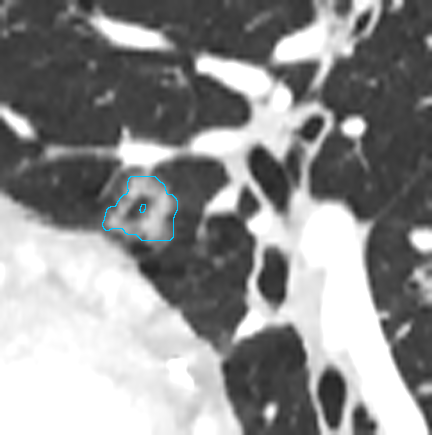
Chest CT, targeted sagittal reformat, lung window settings.
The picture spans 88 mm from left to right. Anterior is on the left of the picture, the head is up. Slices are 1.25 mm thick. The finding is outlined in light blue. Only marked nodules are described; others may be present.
Description: There is a subsolid nodule in the lung, measuring about 15 x 14 mm.
Summary: 15 mm subsolid nodule in the lung.